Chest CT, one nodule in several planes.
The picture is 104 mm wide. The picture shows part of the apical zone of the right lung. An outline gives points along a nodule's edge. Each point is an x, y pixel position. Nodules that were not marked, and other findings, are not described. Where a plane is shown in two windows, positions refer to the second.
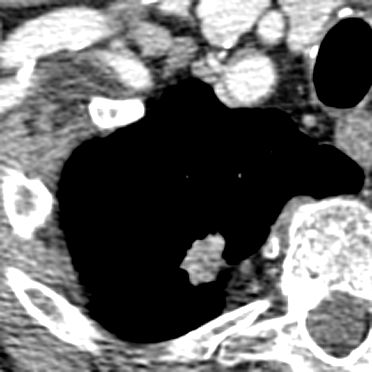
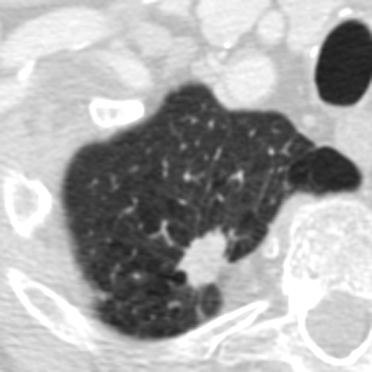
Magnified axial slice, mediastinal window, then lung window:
Solid nodule in the right apical lung, about 1.9 x 1.3 cm. It is of uniform soft-tissue density and hides the vessels within it. On the soft-tissue window it remains visible, about 40 HU. Its outline runs through (218, 227) (202, 239) (196, 239) (186, 249) (179, 267) (186, 274) (186, 281) (197, 291) (212, 286) (229, 268) (229, 261) (224, 257) (226, 239).
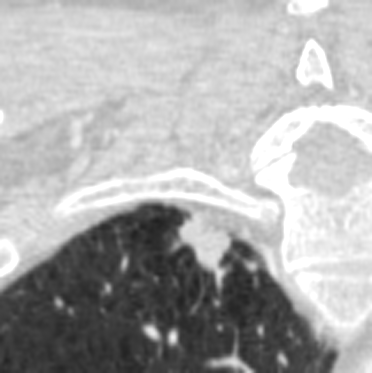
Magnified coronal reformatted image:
About 1.7 x 1.3 cm here. Its outline runs through (185, 219) (182, 242) (196, 250) (203, 268) (218, 268) (224, 253) (231, 247) (229, 231) (217, 226) (221, 216) (192, 215).
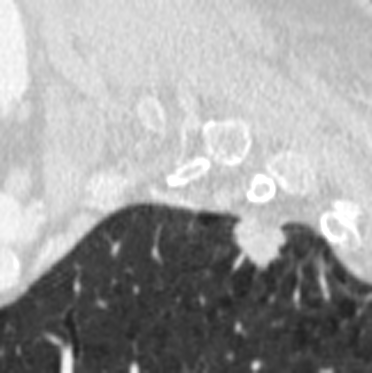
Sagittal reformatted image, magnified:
The nodule measures about 1.6 x 1.5 cm here. Its outline runs through (243, 215) (235, 226) (240, 251) (248, 254) (259, 268) (266, 268) (286, 244) (288, 236) (284, 220) (280, 215).
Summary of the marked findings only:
Solid nodule in the right apical zone. It has a volume of about 1.6 mL and a craniocaudal extent of 15 mm.